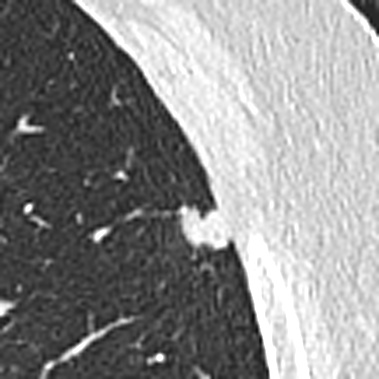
Thoracic CT, targeted axial image, lung window (level -550, width 1400 HU).
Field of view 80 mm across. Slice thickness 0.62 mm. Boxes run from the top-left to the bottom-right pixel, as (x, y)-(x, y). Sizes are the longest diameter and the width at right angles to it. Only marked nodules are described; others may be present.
FINDINGS: A solid nodule is seen in the lung; it measures about 1.0 x 0.8 cm on this slice. It is larger on the slices below. It lies within (190, 211)-(227, 252).